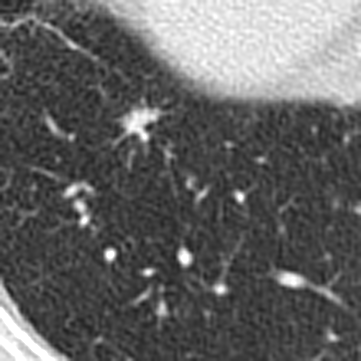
Thoracic CT, five magnified axial slices from top to bottom, lung window (level -500, width 1500 HU).
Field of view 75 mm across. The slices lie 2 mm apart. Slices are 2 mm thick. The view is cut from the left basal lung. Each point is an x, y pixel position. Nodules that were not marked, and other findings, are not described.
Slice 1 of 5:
A solid lung nodule is seen in the left basal zone; it measures about 9 x 7 mm on this slice. Location on the image: (134, 125).
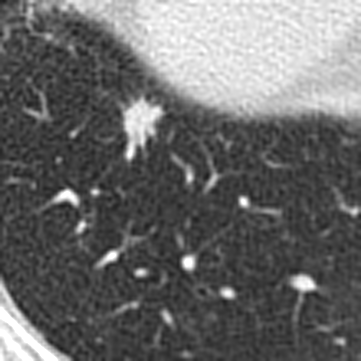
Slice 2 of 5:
This slice shows a solid lung nodule of about 13 x 8 mm in the left basal lung. It is of uniform soft-tissue density and hides the vessels within it.
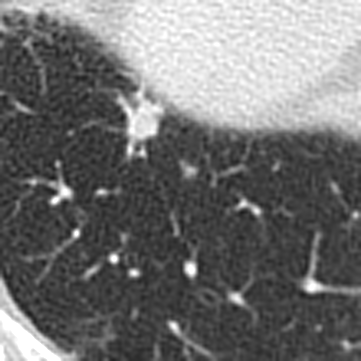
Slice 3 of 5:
There is an irregular solid lung nodule in the basal zone of the left lung, measuring about 14 x 10 mm.
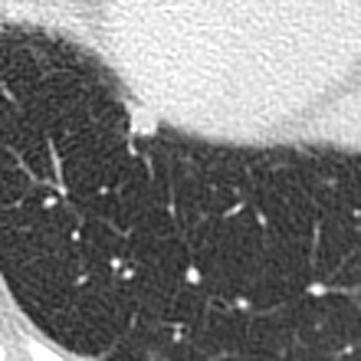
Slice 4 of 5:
A solid lung nodule is seen in the left basal zone; it measures about 10 x 7 mm on this slice.
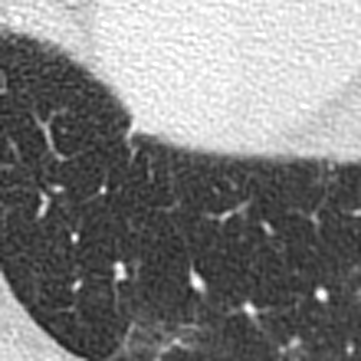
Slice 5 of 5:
There is a solid lung nodule in the left basal lung, measuring about 8 x 4 mm. Location on the image: (139, 129).
Conclusion: Solid lung nodule in the left basal lung, up to 14 mm on these images.